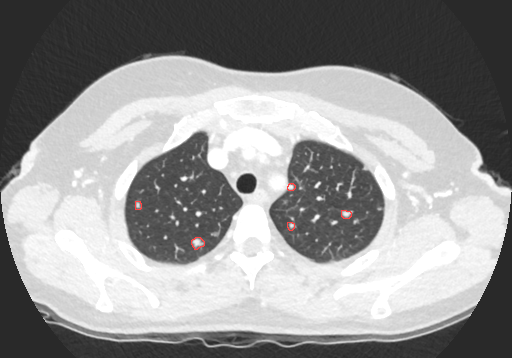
Chest CT, axial slice, lung window.
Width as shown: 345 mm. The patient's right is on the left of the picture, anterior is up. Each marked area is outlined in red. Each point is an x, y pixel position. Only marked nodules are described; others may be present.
FINDINGS: This slice shows five pulmonary nodules. (1) 5 mm nodule in the right upper lung, at (138, 205). (2) Nodule, 8 mm, in the right upper lung, posterior, peripheral, at (197, 242). (3) 5 mm nodule in the left upper lung, at (290, 225). (4) 4 mm nodule in the upper zone of the left lung, against the mediastinum or hilum, at (291, 187). (5) Nodule, 6 mm, in the left upper zone, away from the chest wall, at (345, 214).
IMPRESSION: Multiple pulmonary nodules in both lungs, up to 8 mm here.